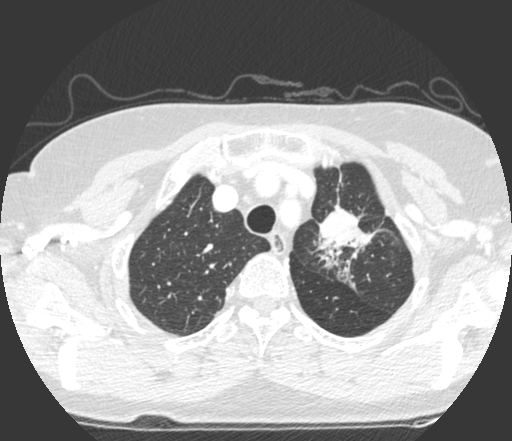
Chest CT with intravenous contrast, transverse slice, lung window settings.
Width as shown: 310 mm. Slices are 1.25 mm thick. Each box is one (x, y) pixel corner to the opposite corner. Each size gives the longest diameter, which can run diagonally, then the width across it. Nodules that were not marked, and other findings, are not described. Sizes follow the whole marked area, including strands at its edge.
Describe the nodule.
This slice shows a solid mass of about 34 x 28 mm in the left upper zone.
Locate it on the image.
Position: (319, 205) to (373, 248).